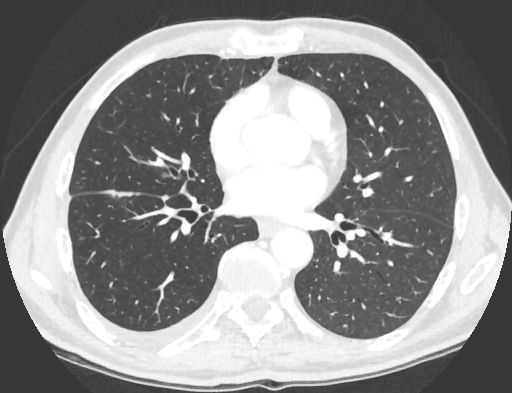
Thoracic CT, series of six axial images, cranial to caudal, lung window settings.
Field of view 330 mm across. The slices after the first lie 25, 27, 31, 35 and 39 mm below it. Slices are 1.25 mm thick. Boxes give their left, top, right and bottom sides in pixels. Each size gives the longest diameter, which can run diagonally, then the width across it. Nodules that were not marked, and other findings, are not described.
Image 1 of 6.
No marked nodule on this slice.
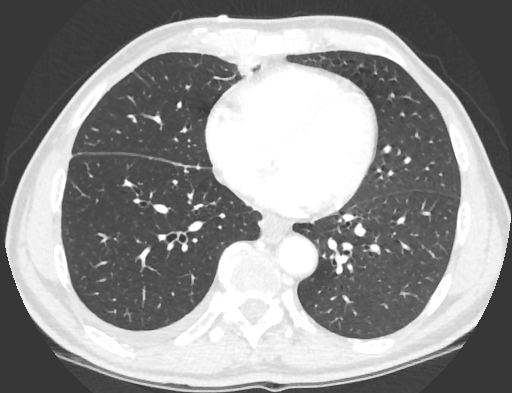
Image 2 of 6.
There is a solid nodule in the lung, anterior, measuring about 15 by 10 mm. Position: left=237, top=60, right=257, bottom=75.
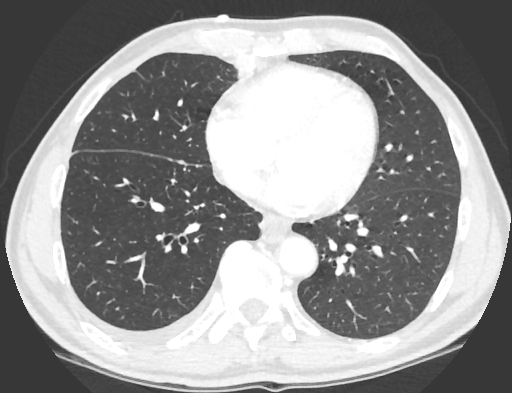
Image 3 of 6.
A solid nodule is seen in the lung, anterior; it measures about 13 by 12 mm on this slice. Location on the image: left=236, top=55, right=254, bottom=72.
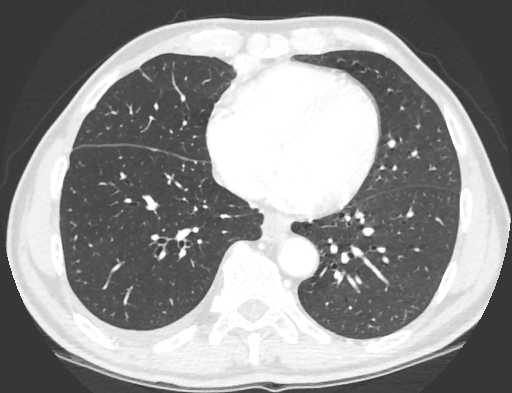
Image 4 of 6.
A solid nodule is seen in the lung, anteriorly; it measures about 18 by 16 mm on this slice. It is dense throughout, with no ground-glass part. Position: left=232, top=55, right=259, bottom=79.
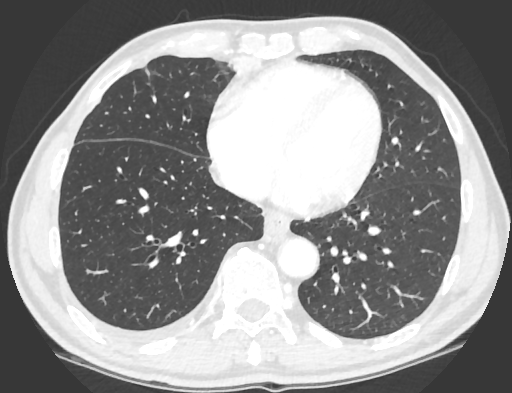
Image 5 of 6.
An ovoid solid nodule is seen in the lung, anteriorly; it measures about 20 by 12 mm on this slice. Location on the image: left=231, top=56, right=261, bottom=74.
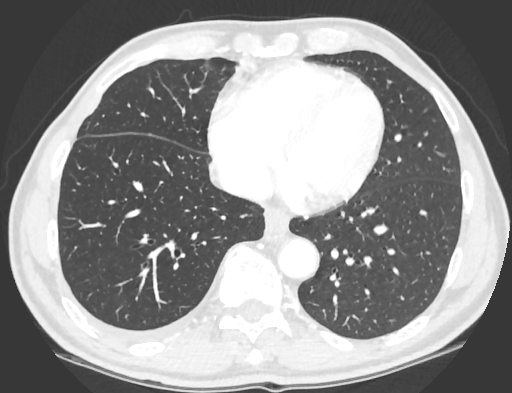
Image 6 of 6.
This slice shows a solid nodule of about 13 by 8 mm in the lung, anterior. Position: left=240, top=59, right=256, bottom=70.
Summary: Solid nodule in the lung, up to 20 mm on these images.